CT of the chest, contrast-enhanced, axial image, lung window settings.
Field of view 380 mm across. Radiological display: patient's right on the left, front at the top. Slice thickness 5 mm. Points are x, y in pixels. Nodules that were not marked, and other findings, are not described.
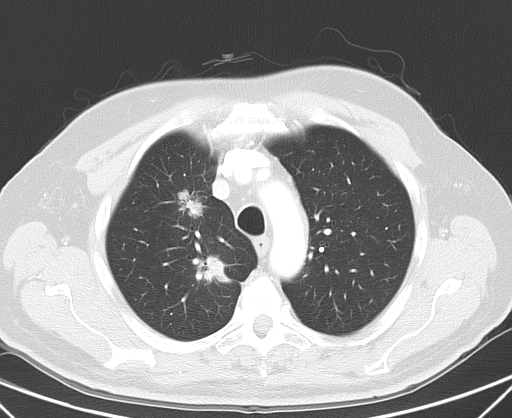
Description: There are three pulmonary nodules on this slice. (1) Solid lung nodule, 9 mm, in the right upper zone, at (183, 196). (2) 15 x 14 mm solid lung nodule in the right upper lung, at (196, 209). (3) Solid lung nodule, 20 x 16 mm, in the right upper lung, at (216, 270).
Conclusion: Three pulmonary nodules in the right lung, the largest 20 mm on this slice.